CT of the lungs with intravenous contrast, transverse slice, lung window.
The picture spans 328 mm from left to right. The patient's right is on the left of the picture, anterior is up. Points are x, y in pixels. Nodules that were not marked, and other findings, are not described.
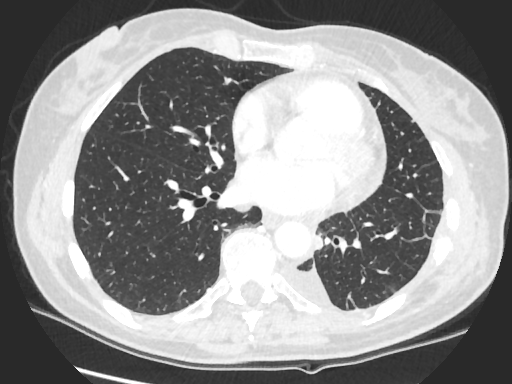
On this image: A nodule is seen in the right lower lung, posteriorly; it measures about 2 mm on this slice. It is larger on the slices below. Location on the image: (154, 256).